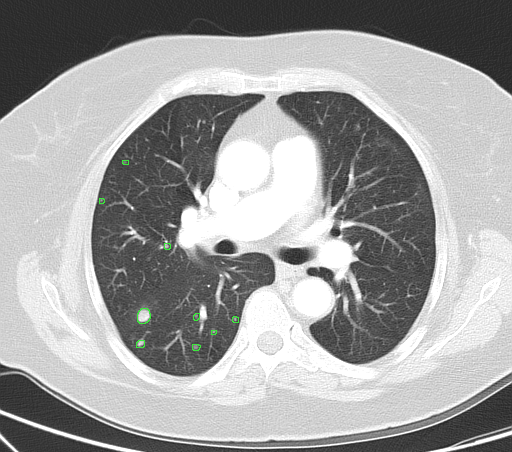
CT of the lungs with intravenous contrast, axial image, lung window.
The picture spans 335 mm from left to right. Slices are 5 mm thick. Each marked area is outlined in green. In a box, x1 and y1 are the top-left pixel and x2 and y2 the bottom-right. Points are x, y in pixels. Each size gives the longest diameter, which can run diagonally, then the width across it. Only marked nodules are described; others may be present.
- Findings: Nine nodules are seen on this slice. (1) Lung nodule, 3 mm, in the right mid lung, at (101, 200). (2) 3 mm lung nodule in the right mid lung, anteriorly, peripheral, at (125, 162). (3) 5 mm lung nodule in the right mid zone, posteriorly, within x1=137 y1=341 x2=143 y2=346. (4) Lung nodule, 10 by 8 mm, in the mid zone of the right lung, posteriorly, within x1=138 y1=309 x2=149 y2=322. (5) Lung nodule, 4 mm, in the right mid lung, at (167, 246). (6) 4 mm lung nodule in the mid zone of the right lung, posteriorly, surrounded by aerated lung, at (196, 316). (7) 4 mm lung nodule in the right mid zone, posterior, within x1=193 y1=345 x2=199 y2=349. (8) 3 mm lung nodule in the mid zone of the right lung, posterior, away from the chest wall, at (213, 332). (9) Lung nodule, 4 mm, in the mid zone of the right lung, posterior, abutting the mediastinal or hilar structures, at (235, 319).
- Impression: Multiple pulmonary nodules in the right lung, up to 10 mm here.